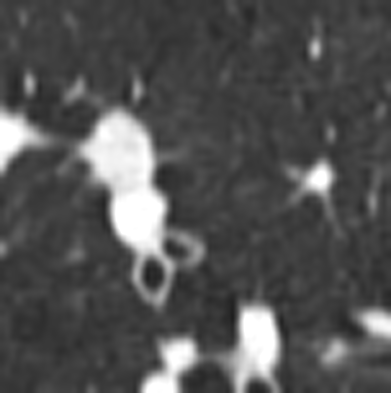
Thoracic CT, magnified sagittal reformatted image, lung window (level -550, width 1400 HU).
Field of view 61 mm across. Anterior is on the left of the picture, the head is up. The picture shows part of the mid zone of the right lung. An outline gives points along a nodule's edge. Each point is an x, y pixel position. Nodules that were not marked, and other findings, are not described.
{"findings": "An oval solid nodule is seen in the right mid zone; it measures about 12 x 9 mm on this plane.", "position": "105,117 89,145 93,158 111,179 152,178 159,165 147,136 125,110.", "impression": "Solid nodule in the right mid lung, 12 mm."}